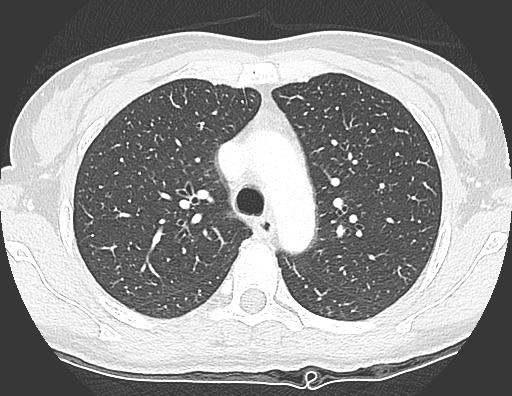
Thoracic CT, contrast-enhanced, series of three axial images, cranial to caudal, lung window (level -600, width 1500 HU).
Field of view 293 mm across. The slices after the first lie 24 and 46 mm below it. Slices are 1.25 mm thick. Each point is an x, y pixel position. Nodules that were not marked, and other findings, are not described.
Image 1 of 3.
No marked nodule on this slice.
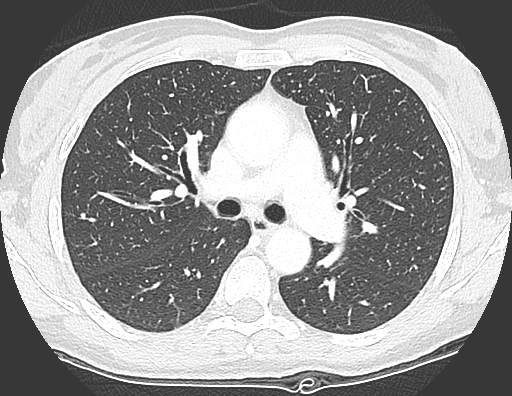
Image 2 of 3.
Nodule in the right mid lung, about 4 mm. Position: (83, 215).
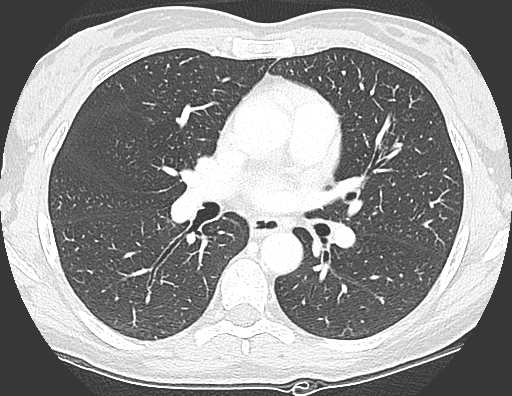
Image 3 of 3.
No nodule is marked on this slice.
IMPRESSION: Nodule in the right mid lung, up to 4 mm on these images.